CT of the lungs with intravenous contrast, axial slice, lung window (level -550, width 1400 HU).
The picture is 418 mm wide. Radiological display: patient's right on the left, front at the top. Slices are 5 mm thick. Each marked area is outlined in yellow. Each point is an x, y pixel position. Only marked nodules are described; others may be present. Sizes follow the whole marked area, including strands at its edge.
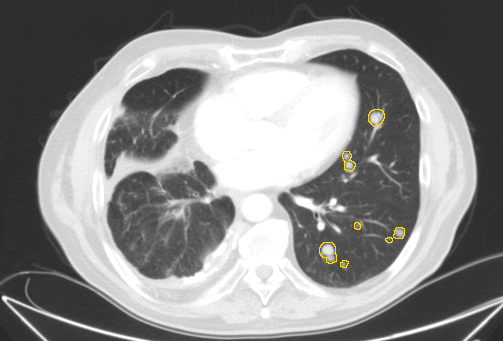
- Findings: At least seven nodules are seen on this slice. (1) 17 by 13 mm nodule in the left lung, posteriorly, surrounded by aerated lung, at (327, 250). (2) Nodule, 5 mm, in the left lung, posteriorly, surrounded by aerated lung, at (344, 263). (3) Cluster of touching nodules or irregular nodule, 16 by 9 mm, in the left lung, at (349, 165). (4) Nodule, 5 mm, in the left lung, posteriorly, away from the chest wall, at (357, 225). (5) Solid nodule, 14 by 12 mm, in the left lung, anteriorly, away from the chest wall, at (376, 116). (6) 5 by 3 mm nodule in the left lung, posterior, at (389, 239). (7) Nodule, 10 by 8 mm, in the left lung, posterior, close to the pleura, at (399, 232).
- Impression: Multiple pulmonary nodules in the left lung, up to 17 mm here.